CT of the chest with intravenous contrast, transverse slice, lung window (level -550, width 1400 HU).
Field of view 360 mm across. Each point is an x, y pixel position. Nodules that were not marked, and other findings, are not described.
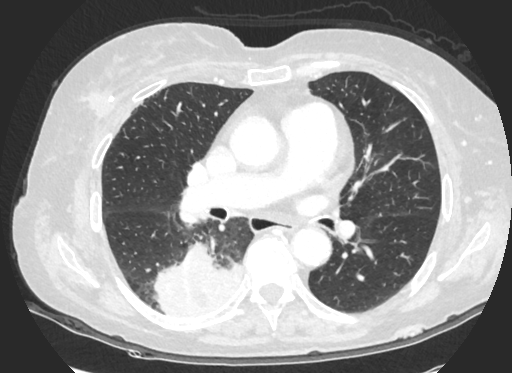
There is a solid mass in the mid zone of the right lung, posterior, measuring about 6.7 x 5.1 cm. It is dense throughout, with no ground-glass part. Location on the image: (195, 288).